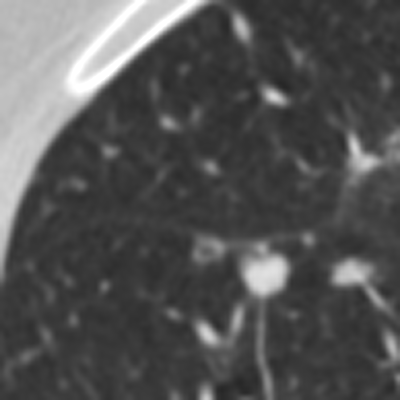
Chest CT, targeted axial slice, lung window (level -450, width 1500 HU).
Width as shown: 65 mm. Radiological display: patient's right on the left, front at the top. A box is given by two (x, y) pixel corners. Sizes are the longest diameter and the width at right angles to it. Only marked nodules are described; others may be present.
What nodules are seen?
There are three pulmonary nodules on this slice. (1) 0.6 x 0.5 cm nodule, away from the chest wall, within (190, 235)-(226, 267). (2) Solid nodule, 0.9 x 0.9 cm, away from the chest wall, within (243, 247)-(292, 296). (3) Nodule, 0.6 x 0.4 cm, within (338, 260)-(370, 279).